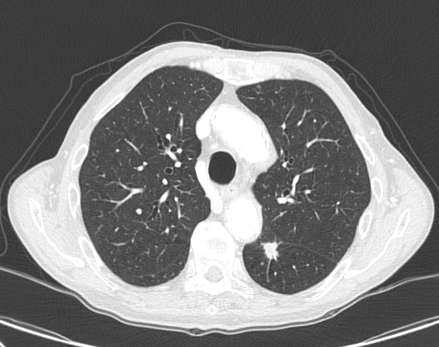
Chest CT with intravenous contrast, whole-chest slice followed by magnified views.
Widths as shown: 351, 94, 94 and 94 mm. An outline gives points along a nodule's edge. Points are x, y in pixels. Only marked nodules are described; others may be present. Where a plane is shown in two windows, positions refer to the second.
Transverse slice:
This slice shows a solid nodule of about 2.0 x 1.4 cm in the left upper zone, posterior. Its edge follows (261, 243) (269, 260) (274, 258) (277, 261) (276, 249) (278, 247) (278, 244) (276, 242).
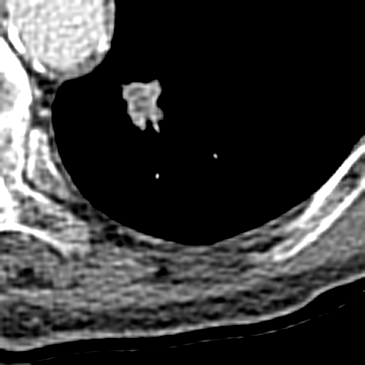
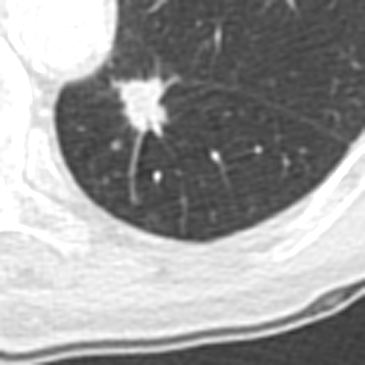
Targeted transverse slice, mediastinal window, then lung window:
Solid nodule in the lung, about 2.0 x 1.4 cm. Its edge follows (114, 81) (112, 87) (118, 91) (137, 134) (141, 136) (153, 130) (164, 138) (161, 102) (167, 95) (167, 85) (160, 78).
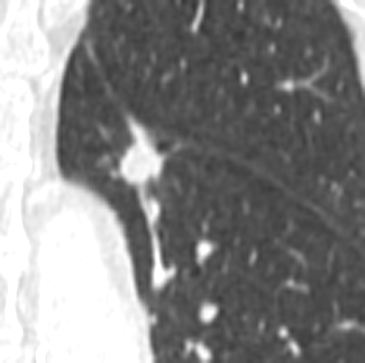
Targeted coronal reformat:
A solid nodule is seen in the lung; it measures about 1.4 x 1.1 cm on this plane. Its edge follows (156, 141) (138, 141) (122, 158) (116, 178) (142, 190) (154, 182) (165, 166) (165, 154).
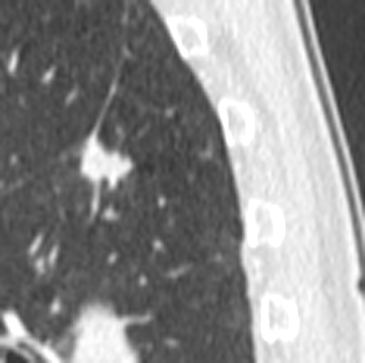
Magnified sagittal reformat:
A solid nodule is seen in the lung; it measures about 1.4 x 1.3 cm on this plane. Its edge follows (89, 141) (81, 156) (81, 170) (96, 190) (110, 190) (131, 172) (132, 159) (125, 152) (106, 151) (100, 141).
Conclusion: Solid nodule in the left upper lung. It has a volume of about 1.1 mL and a craniocaudal extent of 13 mm.